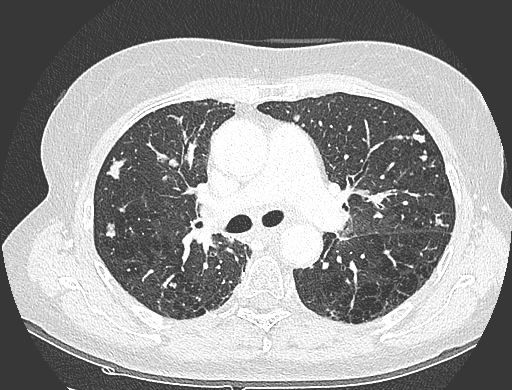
CT of the chest, contrast-enhanced, an overview slice, then enlarged views.
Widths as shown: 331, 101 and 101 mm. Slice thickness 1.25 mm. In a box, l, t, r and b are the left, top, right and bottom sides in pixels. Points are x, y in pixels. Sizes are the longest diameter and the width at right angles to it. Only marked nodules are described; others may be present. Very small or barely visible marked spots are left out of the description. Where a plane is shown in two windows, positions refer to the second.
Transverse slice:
This slice shows ten pulmonary nodules. (1) Nodule, 10 by 8 mm, in the mid zone of the right lung, within l=106, t=223, r=116, b=237. (2) Solid nodule, 16 by 11 mm, in the right lung, subpleural, within l=106, t=158, r=125, b=179. (3) Nodule, 4 mm, in the right lung, away from the chest wall, at (165, 178). (4) Nodule, 6 by 4 mm, in the right lung, posterior, away from the chest wall, within l=169, t=282, r=177, b=288. (5) Nodule, 6 mm, in the right lung, anteriorly, away from the chest wall, within l=169, t=159, r=178, b=167. (6) 5 mm nodule in the mid zone of the left lung, anterior, within l=293, t=115, r=300, b=121. (7) 3 mm nodule in the left lung, anterior, at (304, 125). (8) Nodule, 8 by 6 mm, in the left lung, anteriorly, close to the pleura, within l=414, t=135, r=425, b=142. (9) Nodule, 5 mm, in the left lung, within l=419, t=155, r=427, b=162. (10) Nodule, 6 by 4 mm, in the left lung, within l=435, t=219, r=442, b=225.
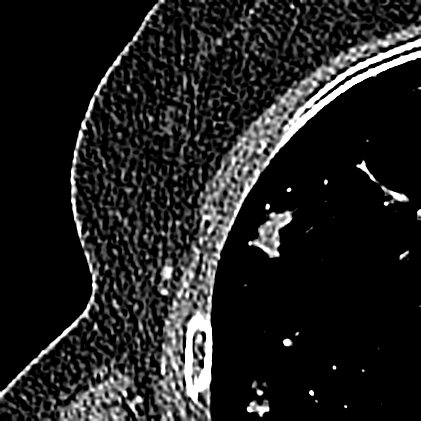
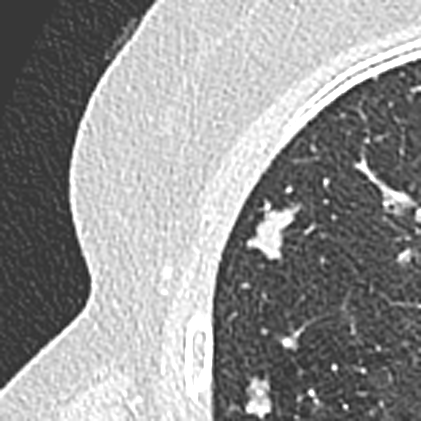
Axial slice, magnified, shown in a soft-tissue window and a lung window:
At least three nodules are seen on this slice. (1) Nodule, 10 by 8 mm, within l=246, t=378, r=274, b=417. (2) Solid nodule, 16 by 11 mm, peripheral, within l=246, t=204, r=299, b=261. (3) 4 mm nodule, surrounded by aerated lung, within l=400, t=249, r=412, b=263.
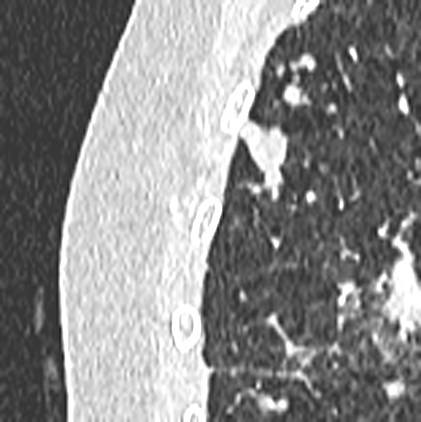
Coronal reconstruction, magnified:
At least two nodules are seen on this plane. (1) 19 by 10 mm solid nodule, within l=244, t=121, r=288, b=195. (2) Nodule, 5 by 3 mm, within l=286, t=84, r=300, b=103.
IMPRESSION: These slices show multiple nodules in both lungs.